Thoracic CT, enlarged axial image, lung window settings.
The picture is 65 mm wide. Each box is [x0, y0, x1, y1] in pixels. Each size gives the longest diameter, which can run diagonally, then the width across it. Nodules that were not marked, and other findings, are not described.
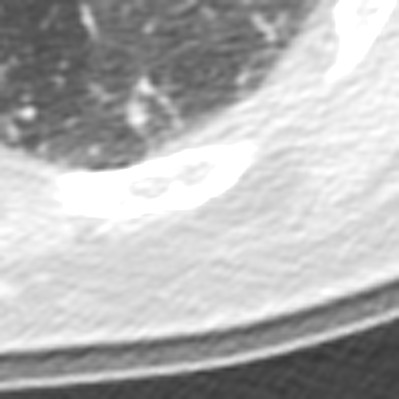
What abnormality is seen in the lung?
A nodule is seen in the lung, close to the pleura; it measures about 0.5 x 0.4 cm on this slice.
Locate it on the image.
It lies within [126, 102, 154, 129].